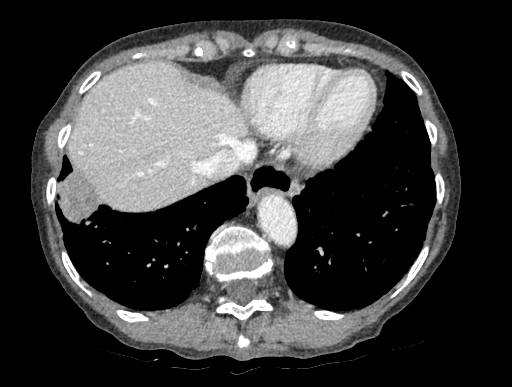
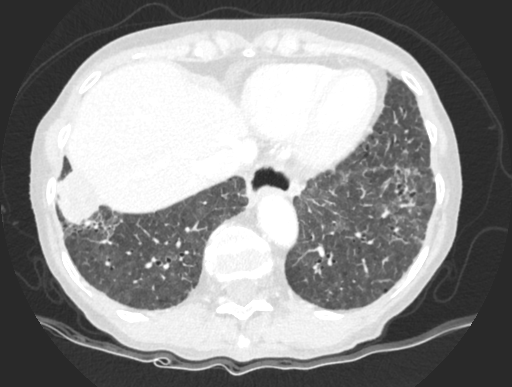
CT of the chest, contrast-enhanced, axial image, shown in a soft-tissue window and a lung window.
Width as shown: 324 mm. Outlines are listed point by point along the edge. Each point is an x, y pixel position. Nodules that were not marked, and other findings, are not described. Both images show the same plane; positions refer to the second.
Description: Solid lesion in the lower zone of the right lung, about 37 by 29 mm. It is of uniform soft-tissue density and hides the vessels within it. It is of soft-tissue attenuation, about 80 HU. Outline: 74,167 66,177 58,183 57,194 60,198 57,203 63,215 70,223 80,225 84,220 88,220 100,210 103,202 76,167.
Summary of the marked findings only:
Right lower lung: solid lesion, 37 mm.